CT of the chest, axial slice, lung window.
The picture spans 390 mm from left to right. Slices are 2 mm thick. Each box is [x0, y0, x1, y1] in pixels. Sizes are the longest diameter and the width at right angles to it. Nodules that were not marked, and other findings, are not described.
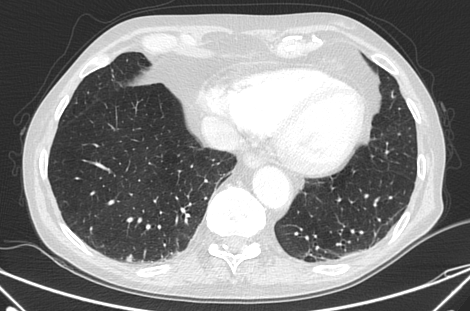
- Findings: Solid pulmonary nodule in the right lower lobe, posterior, about 0.7 x 0.6 cm. It is larger on the slices above.
- Position: [127, 254, 133, 262].